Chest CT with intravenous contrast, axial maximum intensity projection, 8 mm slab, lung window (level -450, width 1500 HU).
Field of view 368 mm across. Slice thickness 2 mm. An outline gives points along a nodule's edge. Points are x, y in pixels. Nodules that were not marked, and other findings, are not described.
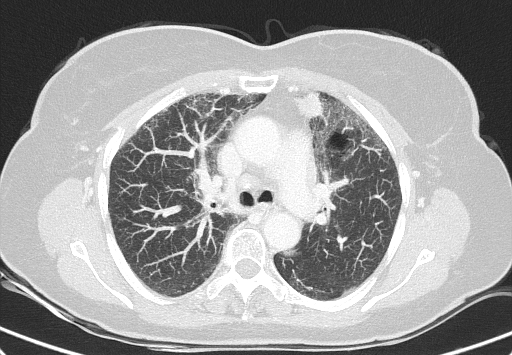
On this image: Solid nodule in the left lung, anterior, about 2.4 x 2.2 cm. Its edge follows 295,99 295,104 298,108 298,112 308,120 311,120 318,116 323,117 324,104 319,98 321,92 309,90 304,96.
Impression: Left lung: solid nodule, 2.4 cm.